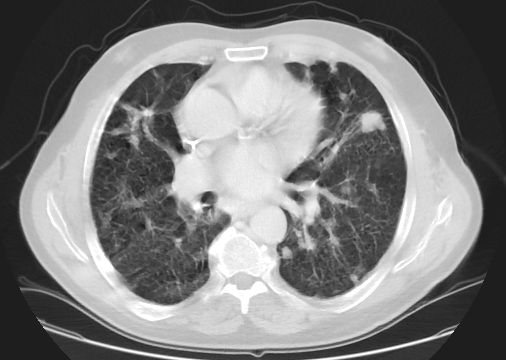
Chest CT with intravenous contrast, axial slice, lung window settings.
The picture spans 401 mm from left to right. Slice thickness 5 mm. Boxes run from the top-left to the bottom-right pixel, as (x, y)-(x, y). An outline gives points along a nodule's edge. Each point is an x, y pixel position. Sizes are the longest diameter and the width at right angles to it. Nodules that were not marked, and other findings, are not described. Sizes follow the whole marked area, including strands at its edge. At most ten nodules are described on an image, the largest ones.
- Findings: This slice shows many lesions. (1) Nodule, 12 by 7 mm, in the right mid lung, subpleural, outline (120, 152) (107, 154) (106, 158) (109, 160) (113, 160). (2) Group of merging nodules or irregular mass, 39 by 33 mm, in the right lung, close to the pleura, within (108, 105)-(144, 150). (3) 12 by 9 mm nodule in the mid zone of the left lung, posteriorly, within (282, 246)-(293, 258). (4) Cluster of touching nodules or irregular nodule, 22 by 14 mm, in the left mid lung, posterior, abutting the mediastinal or hilar structures, outline (295, 229) (295, 231) (298, 235) (299, 247) (303, 249) (312, 250) (317, 243) (316, 244) (309, 239) (308, 242) (306, 244) (304, 244) (302, 242) (301, 231) (298, 229). (5) Nodule, 10 by 8 mm, in the left mid zone, posteriorly, against the mediastinum or hilum, within (305, 217)-(314, 229). (6) 12 by 8 mm nodule in the mid zone of the left lung, within (328, 218)-(336, 232). (7) Cluster of touching nodules or irregular nodule, 11 by 8 mm, in the left mid lung, posterior, surrounded by aerated lung, within (329, 234)-(340, 247). (8) 9 mm nodule in the left mid lung, within (341, 186)-(351, 194). (9) Irregular nodule or cluster of touching nodules, 13 by 7 mm, in the left mid lung, anteriorly, outline (355, 91) (352, 89) (349, 93) (341, 93) (340, 97) (344, 101) (346, 99) (348, 99) (346, 97) (347, 94) (355, 93). (10) 23 by 22 mm solid nodule in the left lung, anteriorly, outline (360, 116) (358, 122) (359, 121) (362, 125) (362, 136) (364, 134) (367, 134) (378, 129) (385, 129) (385, 125) (378, 113) (367, 113) (366, 114) (363, 113).